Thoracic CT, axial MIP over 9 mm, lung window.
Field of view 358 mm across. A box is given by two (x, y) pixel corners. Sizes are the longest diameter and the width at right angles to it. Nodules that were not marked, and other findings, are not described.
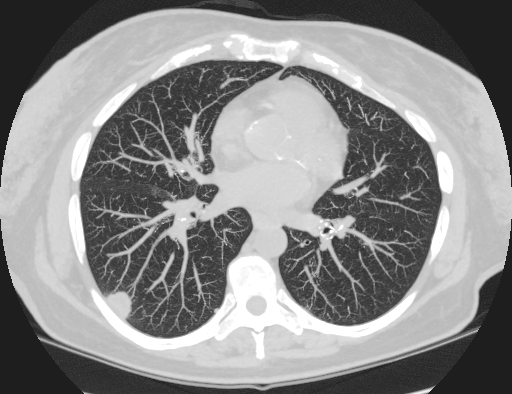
- Findings: Two nodules are seen on this projection. (1) Solid nodule, 23 by 16 mm, in the right lung, posterior, within (106, 291)-(133, 318). (2) 5 by 3 mm nodule in the right lung, posteriorly, within (213, 308)-(219, 313).
- Impression: Multiple pulmonary nodules in the right lung, up to 23 mm here.